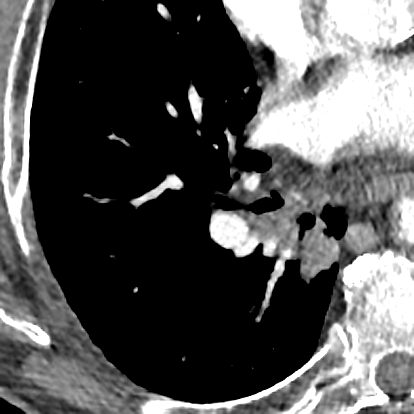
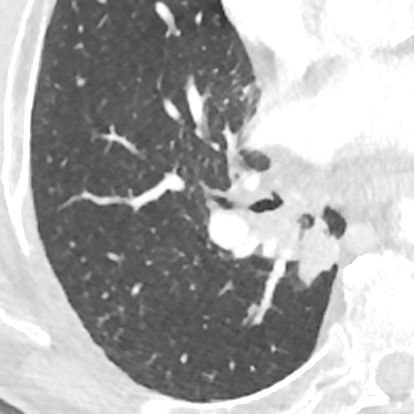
CT of the chest, magnified axial image, mediastinal window, then lung window.
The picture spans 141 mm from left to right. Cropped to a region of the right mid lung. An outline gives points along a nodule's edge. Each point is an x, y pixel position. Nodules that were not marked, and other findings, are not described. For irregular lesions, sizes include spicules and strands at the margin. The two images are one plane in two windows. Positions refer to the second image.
Findings: This slice shows an irregularly shaped solid mass of about 3.5 x 2.2 cm in the mid zone of the right lung, abutting the mediastinal or hilar structures. It is of uniform soft-tissue density and hides the vessels within it. On the soft-tissue window it remains visible, about 60 HU. Its outline runs through (249, 212) (250, 233) (297, 258) (302, 281) (312, 284) (337, 264) (341, 246) (331, 240) (320, 219) (316, 228) (304, 227) (302, 223) (310, 213) (288, 199) (272, 214).
Conclusion: Solid mass in the right mid zone, 3.5 cm.